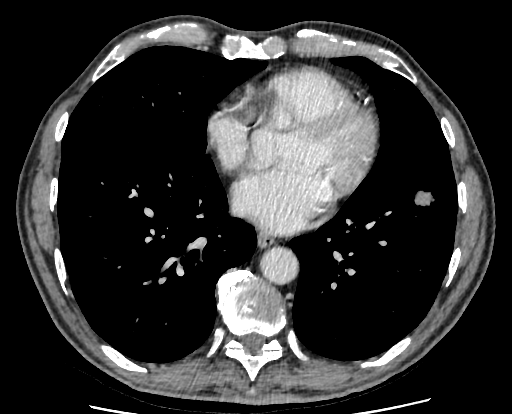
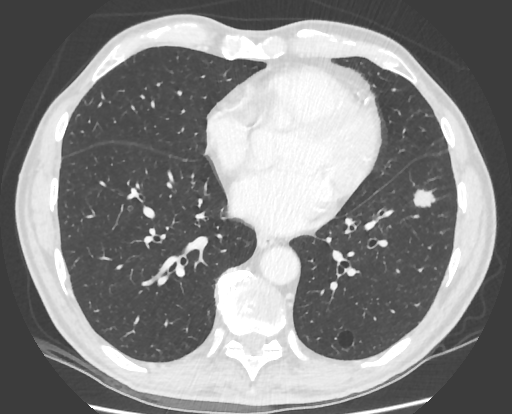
Chest CT, contrast-enhanced, axial image through the lower lungs, shown in a soft-tissue window and a lung window.
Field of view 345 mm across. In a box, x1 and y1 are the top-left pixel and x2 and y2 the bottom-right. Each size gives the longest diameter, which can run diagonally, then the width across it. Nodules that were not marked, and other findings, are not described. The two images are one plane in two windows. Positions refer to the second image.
Description: Solid nodule in the left lower lung, about 16 by 15 mm. Location on the image: x1=413 y1=188 x2=436 y2=209.
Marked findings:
Solid nodule in the lower zone of the left lung, 16 mm.